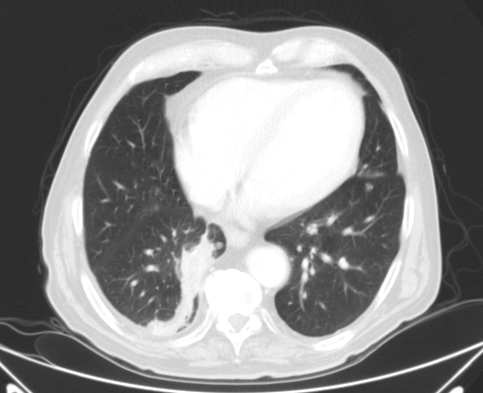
Thoracic CT with intravenous contrast, axial image at the level of the lower lung zones, lung window settings.
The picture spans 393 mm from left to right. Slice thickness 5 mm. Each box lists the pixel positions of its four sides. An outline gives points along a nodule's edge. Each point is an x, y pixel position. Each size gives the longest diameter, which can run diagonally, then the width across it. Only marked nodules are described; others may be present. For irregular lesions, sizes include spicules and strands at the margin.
Findings: At least two lesions are seen on this slice. (1) Irregular mass or group of merging nodules, 94 by 35 mm, in the right lower zone, posteriorly, outline (207, 229) (194, 249) (182, 249) (179, 308) (170, 319) (153, 320) (148, 327) (171, 331) (190, 317) (206, 270) (214, 260) (212, 252) (222, 247) (221, 242) (209, 240). (2) 6 mm nodule in the left lower zone, away from the chest wall, within left=366, top=183, right=373, bottom=190.
Impression: Multiple pulmonary lesions in both lungs, up to 94 mm here.